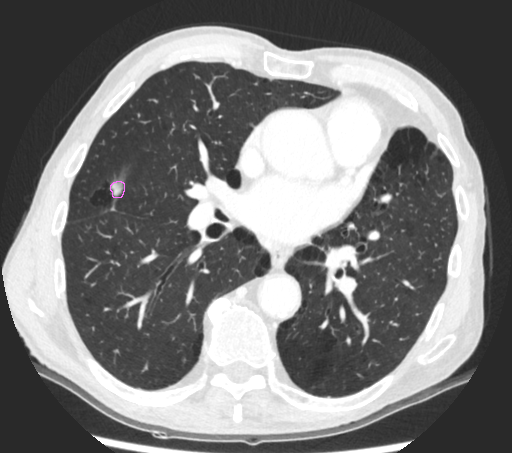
CT of the lungs with intravenous contrast, transverse slice, lung window.
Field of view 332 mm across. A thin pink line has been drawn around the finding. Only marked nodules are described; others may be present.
Round solid lung nodule in the right lung, away from the chest wall, about 10 by 9 mm.